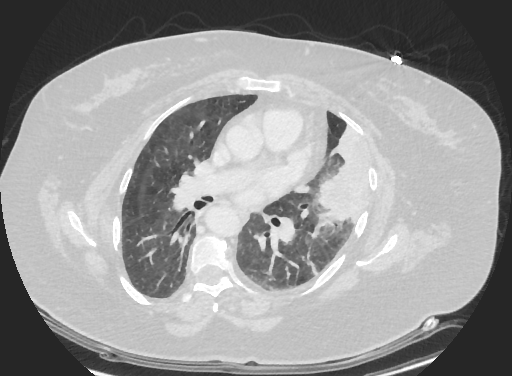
CT of the chest, whole-chest slice followed by magnified views.
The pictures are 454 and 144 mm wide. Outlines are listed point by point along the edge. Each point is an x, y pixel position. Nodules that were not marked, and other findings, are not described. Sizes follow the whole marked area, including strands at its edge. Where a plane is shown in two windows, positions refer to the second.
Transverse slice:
A lobulated or irregular solid mass is seen in the left lung, in contact with the chest wall pleura; it measures about 88 x 46 mm on this slice. Its edge follows (349, 126) (333, 153) (344, 159) (346, 167) (321, 188) (319, 203) (331, 209) (320, 215) (326, 222) (342, 222) (349, 217) (355, 223) (367, 211) (371, 199) (368, 147).
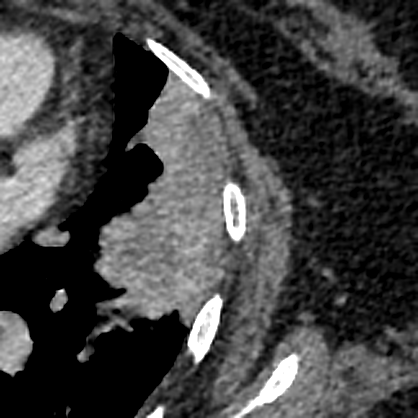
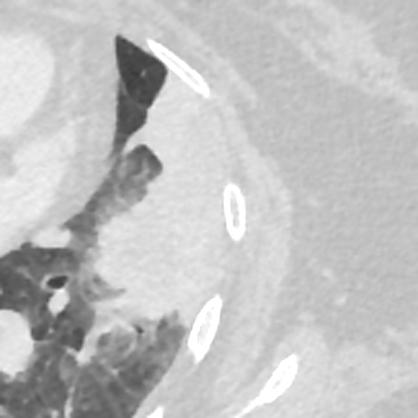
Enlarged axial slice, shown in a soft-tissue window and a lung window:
It measures about 88 x 46 mm on this slice. On the soft-tissue window it remains visible, about 40 HU. Its edge follows (174, 75) (132, 145) (160, 161) (165, 181) (101, 235) (96, 275) (126, 290) (99, 305) (114, 324) (174, 312) (190, 326) (229, 273) (223, 129).
IMPRESSION: Solid mass in the left lung, up to 88 mm on these images.